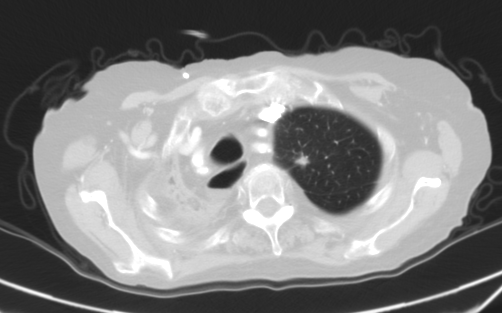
CT of the chest, axial slice, lung window settings.
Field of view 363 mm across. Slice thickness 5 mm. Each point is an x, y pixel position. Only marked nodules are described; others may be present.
Findings: Nodule in the left apical lung, surrounded by aerated lung, about 10 by 7 mm. Location on the image: (303, 161).
IMPRESSION: Left apical lung: nodule, 10 mm.